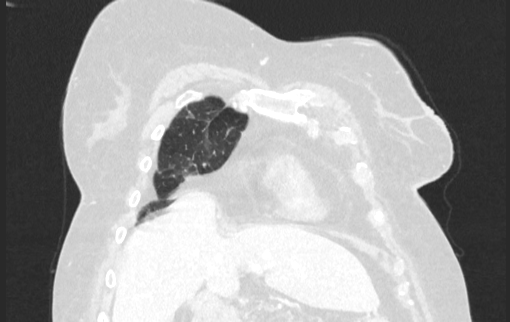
Thoracic CT, contrast-enhanced, coronal reformatted image, lung window settings.
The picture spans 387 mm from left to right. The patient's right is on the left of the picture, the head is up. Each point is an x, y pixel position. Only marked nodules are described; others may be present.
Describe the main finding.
A nodule is seen in the right lung; it measures about 0.4 x 0.4 cm on this plane.
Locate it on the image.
It lies at (204, 164).